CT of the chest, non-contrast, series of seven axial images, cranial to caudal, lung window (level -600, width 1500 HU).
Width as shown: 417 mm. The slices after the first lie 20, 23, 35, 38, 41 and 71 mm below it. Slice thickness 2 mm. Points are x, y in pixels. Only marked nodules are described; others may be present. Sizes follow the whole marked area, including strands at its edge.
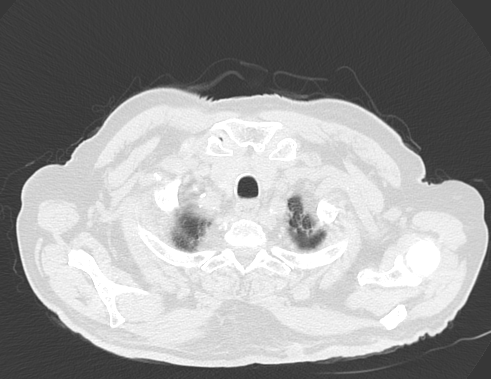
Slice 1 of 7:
No marked nodule on this slice.
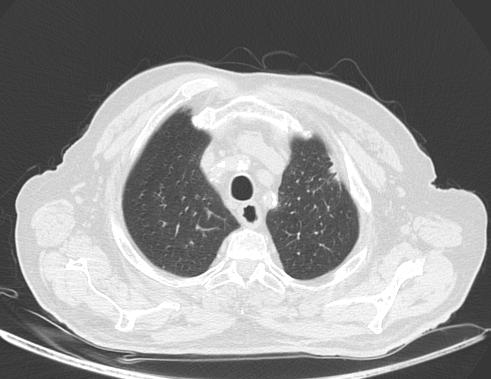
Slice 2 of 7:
A band-like opacity is seen in the left upper lung; it measures about 2.4 x 0.7 cm on this slice. This slice passes near its upper edge. It lies at (333, 169).
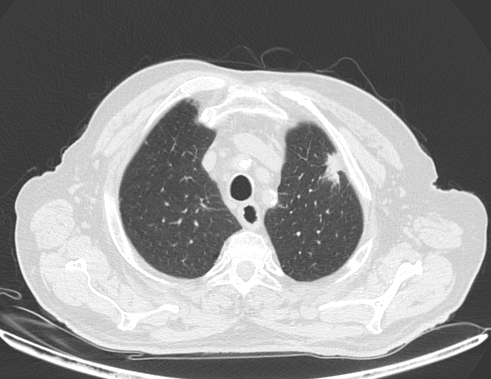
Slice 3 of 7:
About 3.2 x 2.0 cm here. It lies at (333, 165).
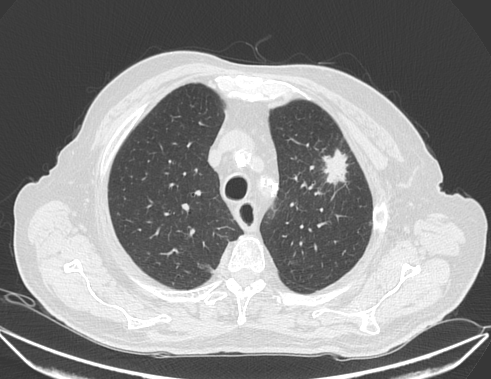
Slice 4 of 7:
It measures about 3.3 x 2.3 cm on this slice. Position: (335, 167).
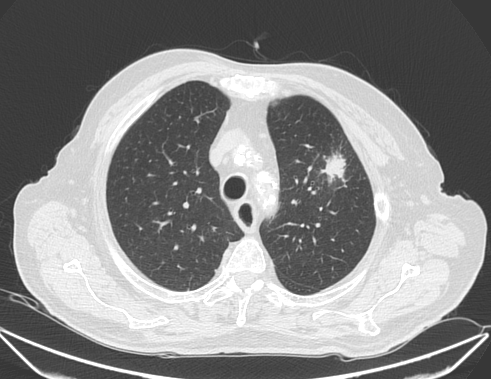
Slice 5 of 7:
The mass measures about 2.8 x 1.9 cm here. Position: (335, 165).
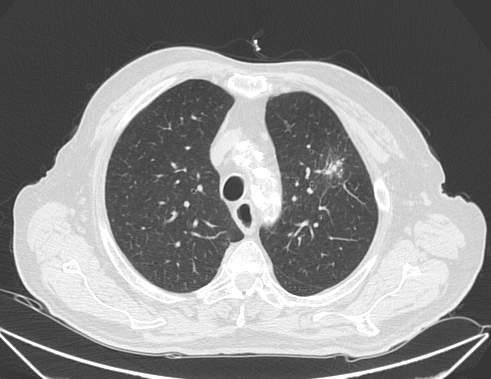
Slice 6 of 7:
About 1.8 x 1.6 cm here. It is larger on the slices above. It lies at (333, 169).
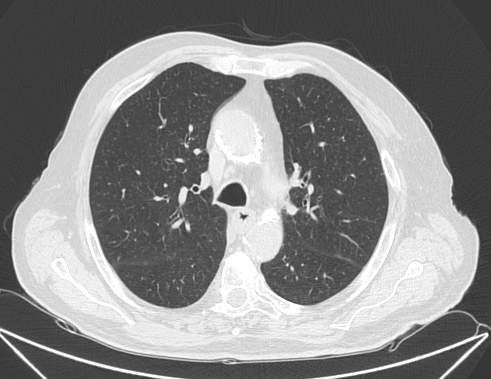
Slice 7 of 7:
No marked nodule on this slice.
Conclusion: Solid mass in the left upper lung, up to 3.3 cm on these images.